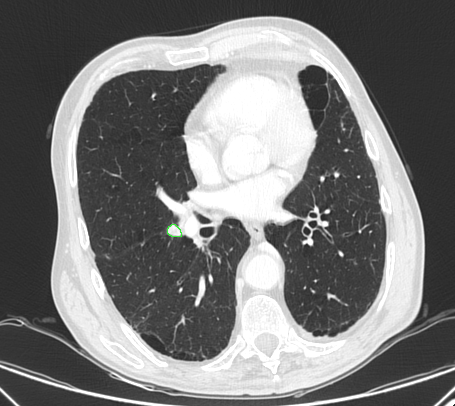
CT of the chest with intravenous contrast, axial image, lung window settings.
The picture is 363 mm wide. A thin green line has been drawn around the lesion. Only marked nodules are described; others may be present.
Description: There is an oval solid nodule in the right mid lung, against the mediastinum or hilum, measuring about 11 x 8 mm. It is dense throughout, with no ground-glass part.